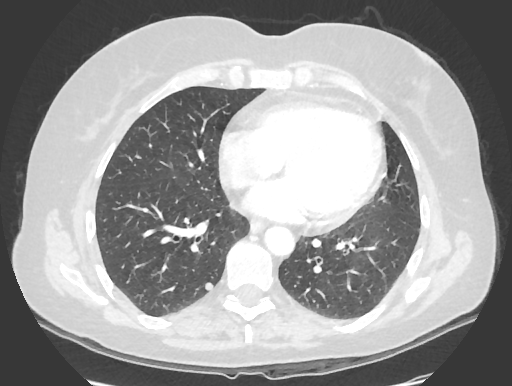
CT of the chest with intravenous contrast, an overview slice, then enlarged views.
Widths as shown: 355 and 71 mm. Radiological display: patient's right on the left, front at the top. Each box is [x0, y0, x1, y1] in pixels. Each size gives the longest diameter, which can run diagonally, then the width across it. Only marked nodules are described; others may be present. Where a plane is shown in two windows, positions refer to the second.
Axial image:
A nodule is seen in the right lower lobe, posteriorly; it measures about 5 mm on this slice. It lies within [206, 284, 213, 290].
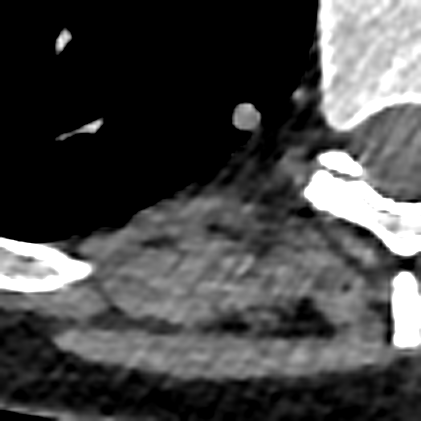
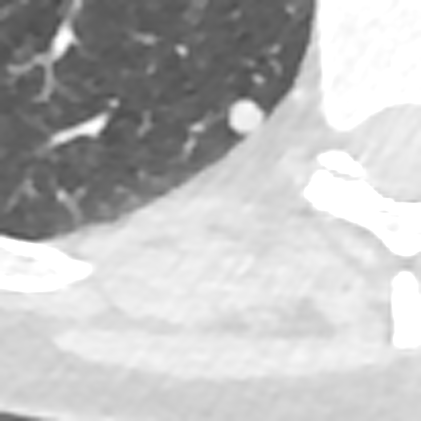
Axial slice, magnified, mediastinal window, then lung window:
About 5 mm here. Its bounding box is [233, 106, 264, 134].
Summary: Nodule in the right lower lobe. It has a volume of about 110 mm³ and a craniocaudal extent of 6 mm.